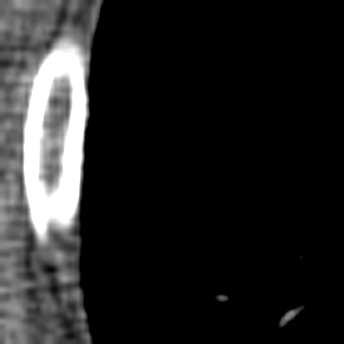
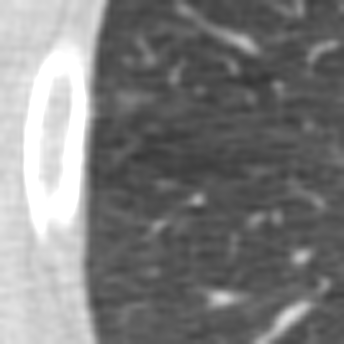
CT of the lungs, enlarged axial slice, mediastinal window, then lung window.
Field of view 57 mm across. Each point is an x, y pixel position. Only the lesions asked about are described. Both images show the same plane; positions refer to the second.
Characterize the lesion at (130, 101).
Nodule in the lung, subpleural, about 0.5 x 0.5 cm. Distance to the pleura is about 4 mm.